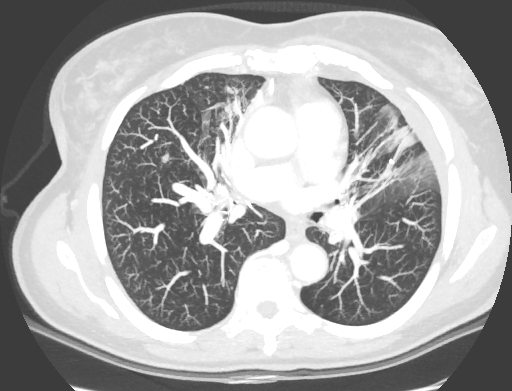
CT of the chest with intravenous contrast, axial maximum intensity projection, 9 mm slab, lung window (level -600, width 1600 HU).
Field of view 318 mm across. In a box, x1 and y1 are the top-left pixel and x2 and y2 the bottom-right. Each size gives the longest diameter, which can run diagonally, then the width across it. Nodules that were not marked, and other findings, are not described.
Description: There is a nodule in the right mid zone, measuring about 0.8 x 0.5 cm. Position: x1=161 y1=153 x2=169 y2=163.
Impression: Right mid lung: nodule, 0.8 cm.